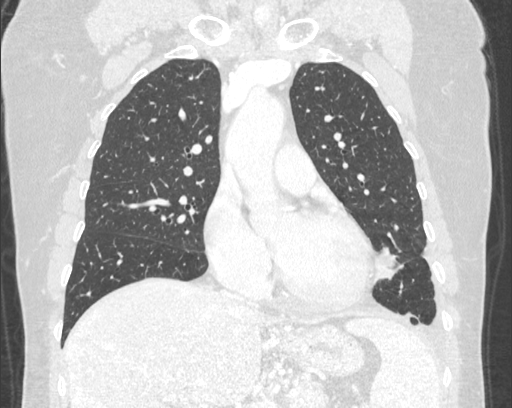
Chest CT, coronal reformat, lung window (level -600, width 1600 HU).
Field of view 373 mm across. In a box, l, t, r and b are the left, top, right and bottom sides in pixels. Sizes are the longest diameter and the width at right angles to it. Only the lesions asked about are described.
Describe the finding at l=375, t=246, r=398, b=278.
Solid lesion in the lower zone of the left lung, about 24 by 19 mm. It is dense throughout, with no ground-glass part.